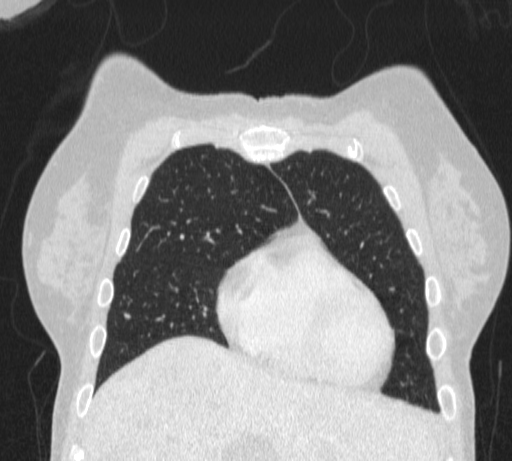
CT of the lungs with intravenous contrast, coronal reformat, lung window.
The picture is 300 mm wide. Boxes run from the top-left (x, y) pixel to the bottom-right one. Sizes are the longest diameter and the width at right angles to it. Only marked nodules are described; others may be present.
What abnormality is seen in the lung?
There is a nodule in the right lower lung, measuring about 5 mm.
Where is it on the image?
It lies within (124, 312) to (130, 320).